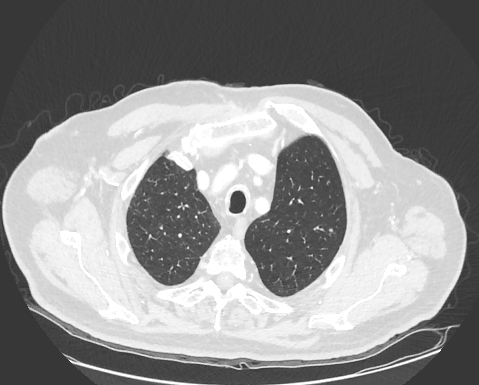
Chest CT with intravenous contrast, series of seven axial images, cranial to caudal, lung window.
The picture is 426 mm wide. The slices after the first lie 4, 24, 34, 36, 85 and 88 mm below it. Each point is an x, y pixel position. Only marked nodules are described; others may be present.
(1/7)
This slice shows a pulmonary nodule of about 4 mm in the left upper lung. Location on the image: (331, 230).
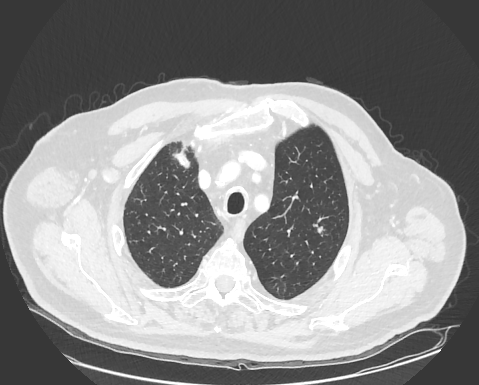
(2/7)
This slice shows a pulmonary nodule of about 7 x 4 mm in the upper zone of the left lung, surrounded by aerated lung. It lies at (320, 230).
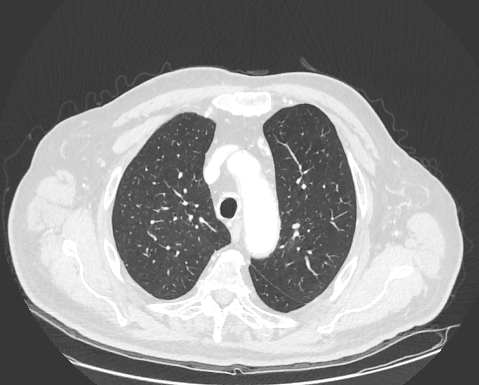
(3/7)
Pulmonary nodule in the upper zone of the right lung, posterior, against the costal pleura, about 3 mm. It lies at (127, 265).
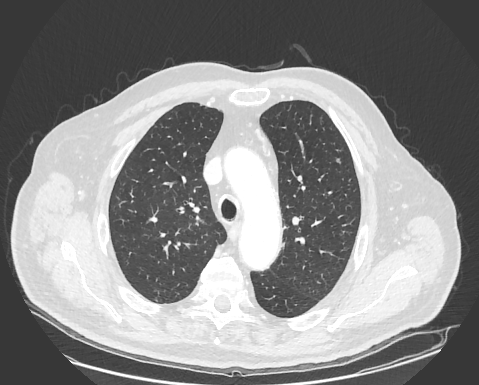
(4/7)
A pulmonary nodule is seen in the left upper lung, anterior; it measures about 5 mm on this slice. It lies at (338, 160).
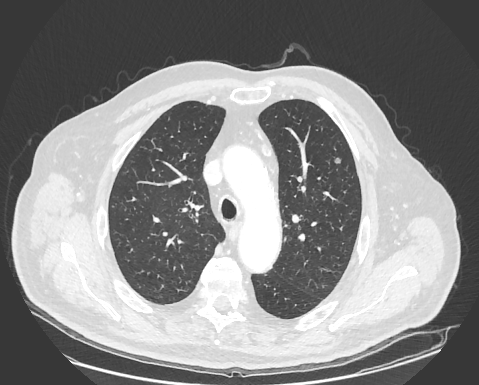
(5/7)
There is a pulmonary nodule in the upper zone of the left lung, anterior, measuring about 6 mm. Position: (338, 161).
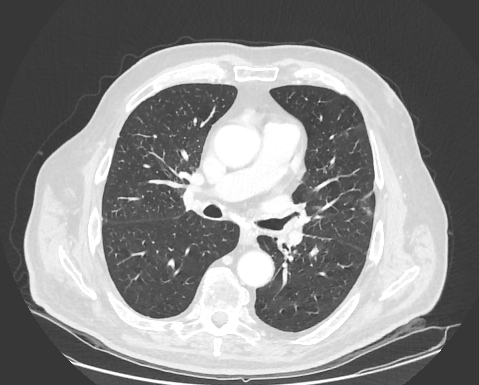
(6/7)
Two nodules are seen on this slice. (1) Pulmonary nodule, 9 x 7 mm, in the mid zone of the left lung, surrounded by aerated lung, at (315, 251). (2) 6 mm pulmonary nodule in the mid zone of the left lung, against the costal pleura, at (369, 213).
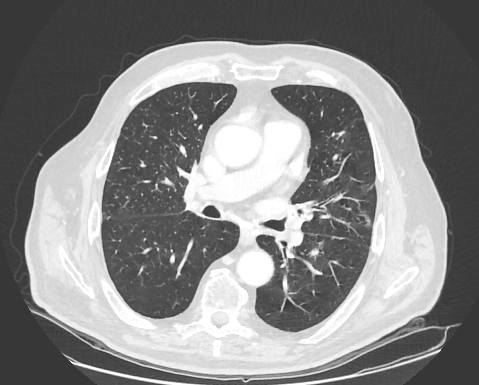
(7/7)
This slice shows an oval pulmonary nodule of about 8 x 6 mm in the left mid lung, away from the chest wall. It lies at (315, 253).
Impression: These slices show multiple nodules in both lungs.